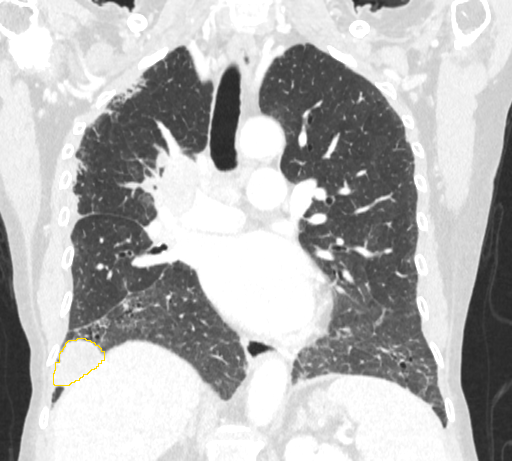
Chest CT with intravenous contrast, coronal reformatted image, lung window settings.
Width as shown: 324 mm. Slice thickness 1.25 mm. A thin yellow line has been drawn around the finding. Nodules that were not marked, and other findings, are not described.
FINDINGS: A solid lesion is seen in the right basal lung; it measures about 3.7 x 2.4 cm on this plane.